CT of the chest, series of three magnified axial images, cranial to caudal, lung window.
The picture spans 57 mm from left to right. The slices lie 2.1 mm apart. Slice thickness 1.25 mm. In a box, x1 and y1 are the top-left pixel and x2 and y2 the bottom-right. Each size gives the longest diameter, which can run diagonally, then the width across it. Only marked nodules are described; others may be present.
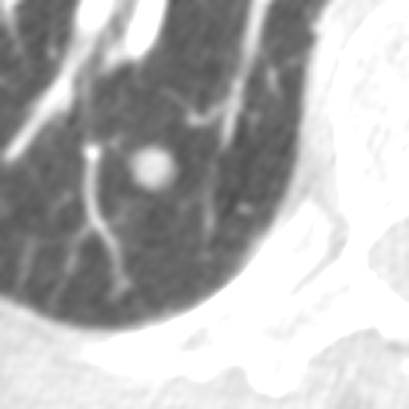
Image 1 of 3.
This slice shows a solid nodule of about 7 mm in the lung. Location on the image: x1=131 y1=147 x2=179 y2=195.
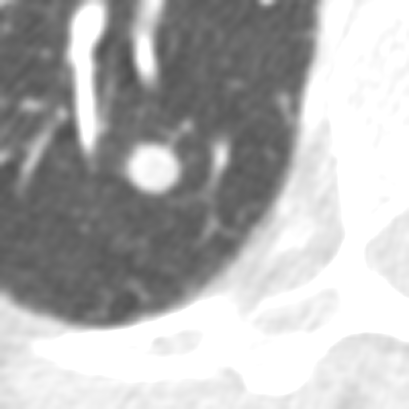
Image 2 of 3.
At this level it is about 8 mm. It is of uniform soft-tissue density and hides the vessels within it. Location on the image: x1=131 y1=143 x2=183 y2=195.
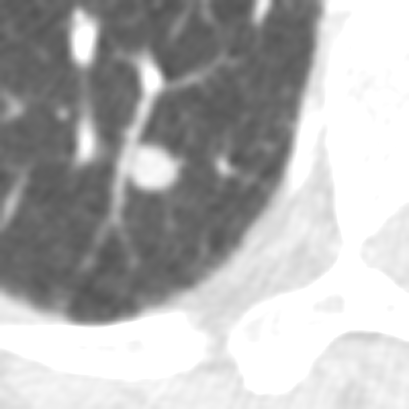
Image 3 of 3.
The nodule measures about 8 mm here. Position: x1=127 y1=143 x2=183 y2=191.
Summary: Solid nodule in the lung, up to 8 mm on these images.